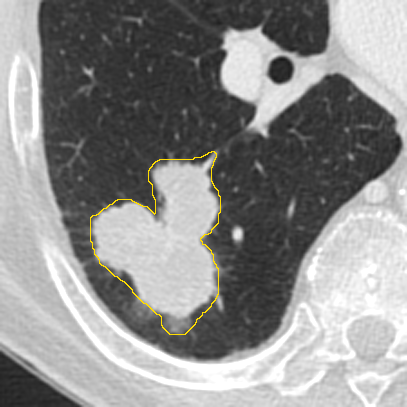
CT of the lungs, axial slice, magnified, lung window settings.
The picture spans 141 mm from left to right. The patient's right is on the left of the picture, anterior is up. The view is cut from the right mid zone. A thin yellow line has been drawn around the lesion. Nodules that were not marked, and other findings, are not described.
There is a solid lung mass in the right mid zone, close to the pleura, measuring about 64 x 48 mm. It is dense throughout, with no ground-glass part.